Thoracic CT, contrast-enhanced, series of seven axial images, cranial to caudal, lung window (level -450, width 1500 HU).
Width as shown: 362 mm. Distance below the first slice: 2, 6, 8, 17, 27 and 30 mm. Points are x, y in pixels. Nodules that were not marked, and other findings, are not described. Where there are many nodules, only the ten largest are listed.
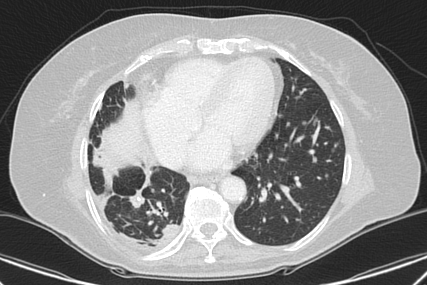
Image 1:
At least 11 nodules are seen on this slice. (1) 0.8 x 0.5 cm cluster of touching nodules or irregular nodule in the left lower zone, at (276, 137). (2) 0.5 x 0.4 cm nodule in the left lower zone, at (279, 116). (3) 0.5 x 0.4 cm nodule in the left lower lung, surrounded by aerated lung, at (289, 123). (4) 0.6 x 0.5 cm nodule in the lower zone of the left lung, at (304, 123). (5) 0.8 x 0.4 cm irregular nodule or cluster of touching nodules in the left lower lung, at (315, 122). (6) 0.7 x 0.5 cm nodule in the left lower zone, surrounded by aerated lung, at (315, 159). (7) 0.4 x 0.3 cm nodule in the left lower lung, at (317, 145). (8) Nodule, 0.4 x 0.3 cm, in the lower zone of the left lung, at (327, 175). (9) 0.5 x 0.4 cm nodule in the left lower zone, at (328, 128). (10) Nodule, 0.5 x 0.3 cm, in the left lower zone, at (333, 150).
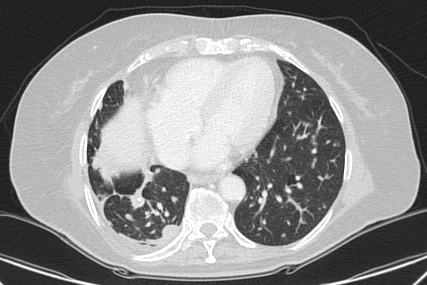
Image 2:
There are eight pulmonary nodules on this slice. (1) 0.5 x 0.4 cm nodule in the left lower lung, posteriorly, subpleural, at (284, 235). (2) Nodule, 0.3 x 0.3 cm, in the left lower zone, anteriorly, at (290, 114). (3) 0.4 x 0.3 cm nodule in the lower zone of the left lung, at (304, 123). (4) Nodule, 0.4 x 0.3 cm, in the left lower zone, at (311, 125). (5) Nodule, 1.1 x 0.5 cm, in the left lower lung, surrounded by aerated lung, at (313, 166). (6) Nodule, 0.3 x 0.2 cm, in the left lower lung, posterior, peripheral, at (319, 209). (7) 0.3 x 0.3 cm nodule in the lower zone of the left lung, posterior, at (324, 207). (8) Nodule, 0.4 x 0.4 cm, in the left lower lung, at (327, 175).
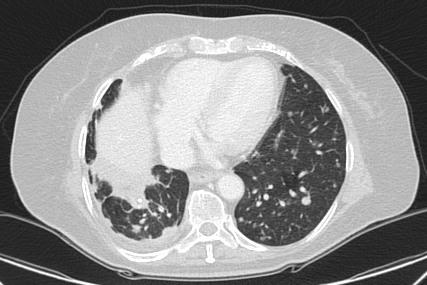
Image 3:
This slice shows many nodules. (1) Nodule, 0.5 x 0.5 cm, in the left lower lung, posteriorly, at (241, 219). (2) Nodule, 0.6 x 0.4 cm, in the lower zone of the left lung, posteriorly, at (255, 225). (3) 0.5 x 0.4 cm nodule in the left lower zone, posteriorly, at (263, 239). (4) Nodule, 0.4 x 0.4 cm, in the lower zone of the left lung, posterior, peripheral, at (269, 237). (5) Nodule, 0.6 x 0.5 cm, in the left lower zone, anteriorly, at (291, 114). (6) Nodule, 0.5 x 0.4 cm, in the left lower zone, away from the chest wall, at (293, 150). (7) 0.9 x 0.8 cm nodule in the lower zone of the left lung, posterior, at (306, 201). (8) Nodule, 0.5 x 0.3 cm, in the lower zone of the left lung, anteriorly, subpleural, at (328, 109). (9) 0.4 x 0.4 cm nodule in the left lower zone, peripheral, at (335, 186). (10) Nodule, 0.5 x 0.4 cm, in the lower zone of the left lung, subpleural, at (338, 165).
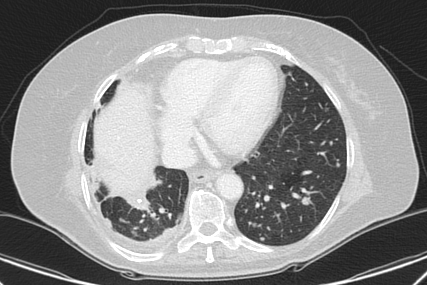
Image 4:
This slice shows eight pulmonary nodules. (1) 0.8 x 0.5 cm nodule in the lower zone of the left lung, posteriorly, at (254, 225). (2) Nodule, 0.5 x 0.4 cm, in the lower zone of the left lung, posterior, at (263, 239). (3) Nodule, 0.5 x 0.3 cm, in the lower zone of the left lung, posterior, surrounded by aerated lung, at (264, 209). (4) 0.4 x 0.2 cm nodule in the left lower zone, posteriorly, away from the chest wall, at (274, 216). (5) 0.8 x 0.7 cm nodule in the lower zone of the left lung, posteriorly, at (305, 201). (6) Nodule, 0.4 x 0.3 cm, in the left basal lung, at (318, 177). (7) 0.5 x 0.4 cm nodule in the left lower zone, anteriorly, close to the pleura, at (327, 109). (8) 0.5 x 0.4 cm nodule in the lower zone of the left lung, peripheral, at (338, 165).
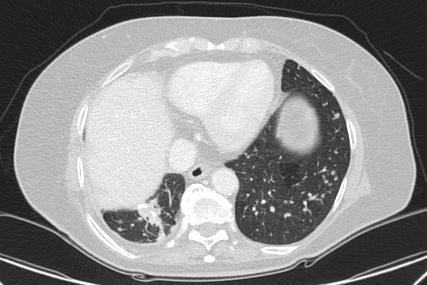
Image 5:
At least six nodules are seen on this slice. (1) 0.3 x 0.2 cm nodule in the left basal zone, posterior, surrounded by aerated lung, at (257, 201). (2) Nodule, 0.4 x 0.3 cm, in the left basal lung, posteriorly, peripheral, at (323, 196). (3) Cluster of touching nodules or irregular nodule, 0.7 x 0.4 cm, in the left basal zone, peripheral, at (326, 182). (4) 0.4 x 0.4 cm nodule in the left basal zone, peripheral, at (333, 173). (5) Cluster of touching nodules or irregular nodule, 0.7 x 0.5 cm, in the basal zone of the left lung, close to the pleura, at (337, 115). (6) 0.5 x 0.3 cm nodule in the left basal lung, subpleural, at (336, 178).
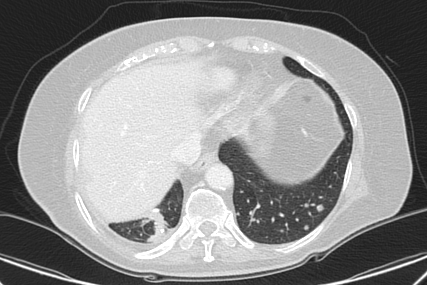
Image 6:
There are three pulmonary nodules on this slice. (1) Nodule, 0.4 x 0.3 cm, in the basal zone of the left lung, posterior, surrounded by aerated lung, at (254, 219). (2) Nodule, 0.5 x 0.4 cm, in the left basal lung, posterior, close to the pleura, at (306, 228). (3) Nodule, 0.7 x 0.6 cm, in the left basal zone, posteriorly, at (320, 208).
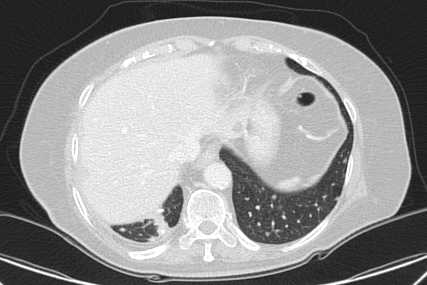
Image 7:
This slice shows two pulmonary nodules. (1) Nodule, 0.4 x 0.4 cm, in the basal zone of the left lung, posteriorly, surrounded by aerated lung, at (306, 205). (2) 0.6 x 0.4 cm nodule in the left basal zone, posterior, at (320, 208).
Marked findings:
Multiple pulmonary nodules in the left lung.